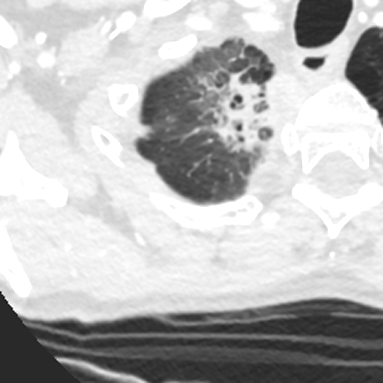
Chest CT, magnified axial image, lung window (level -550, width 1400 HU).
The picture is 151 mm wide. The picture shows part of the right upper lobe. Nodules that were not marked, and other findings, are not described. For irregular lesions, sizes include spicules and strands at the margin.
- Findings: There is a mass in the right upper lobe, measuring about 50 by 38 mm.